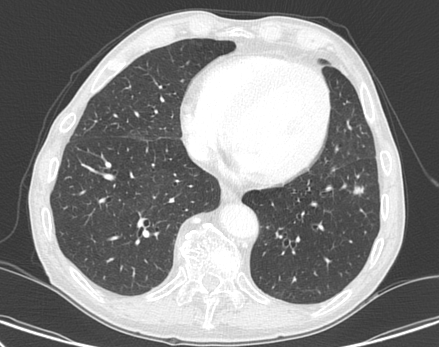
Chest CT, axial image, lung window.
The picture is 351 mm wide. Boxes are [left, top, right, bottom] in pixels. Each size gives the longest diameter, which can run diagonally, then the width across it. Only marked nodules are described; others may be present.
FINDINGS: There is a solid nodule in the left lower zone, measuring about 1.1 x 0.7 cm. Location on the image: [352, 187, 364, 194].